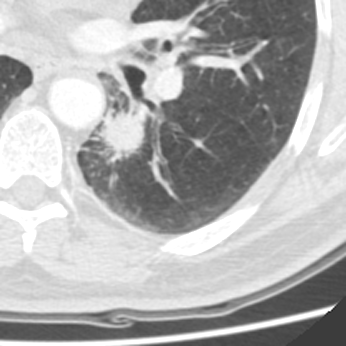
Thoracic CT, targeted transverse slice, lung window settings.
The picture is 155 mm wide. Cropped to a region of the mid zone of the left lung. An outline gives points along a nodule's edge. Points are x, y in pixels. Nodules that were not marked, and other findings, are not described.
This slice shows a solid mass of about 1.8 x 1.7 cm in the mid zone of the left lung. It is larger on the slices above. Outline: 107,125 106,135 112,147 121,149 124,147 137,147 140,144 142,125 138,119 130,115 122,115.